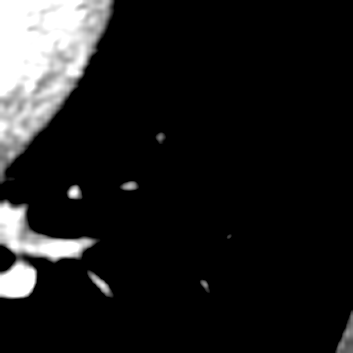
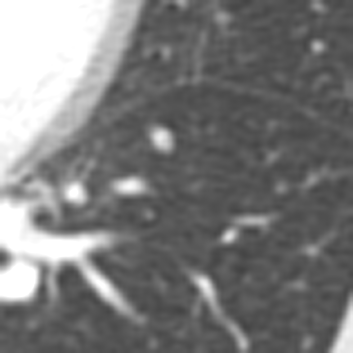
Chest CT, multiplanar views of a lung nodule.
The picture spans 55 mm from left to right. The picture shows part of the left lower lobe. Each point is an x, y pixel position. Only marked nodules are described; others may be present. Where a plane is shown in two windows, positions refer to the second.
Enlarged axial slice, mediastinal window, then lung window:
A lung nodule is seen in the left lower lobe, surrounded by aerated lung; it measures about 4 mm on this slice. Location on the image: (169, 143).
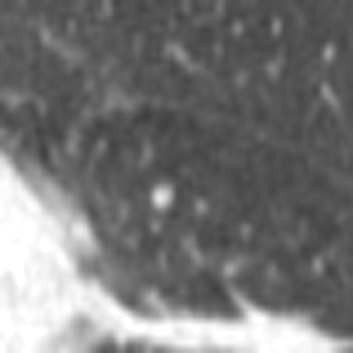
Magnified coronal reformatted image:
There is a lung nodule in the left lower lobe, measuring about 4 mm. Position: (165, 195).
Impression: Lung nodule in the left lower lobe. It is 4 mm at its widest and spans 3 mm craniocaudally.